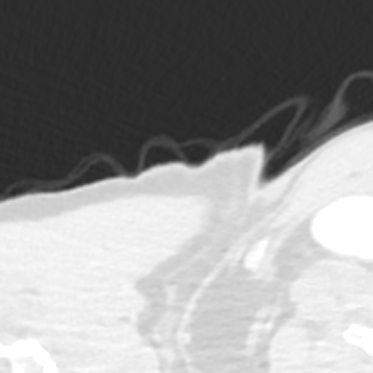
CT of the lungs, axial image, magnified, lung window.
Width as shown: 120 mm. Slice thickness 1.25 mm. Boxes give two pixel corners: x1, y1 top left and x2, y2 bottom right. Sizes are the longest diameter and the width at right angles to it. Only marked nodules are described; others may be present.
FINDINGS: Solid lesion in the lung, about 19 by 14 mm. It lies within x1=204 y1=173 x2=262 y2=214.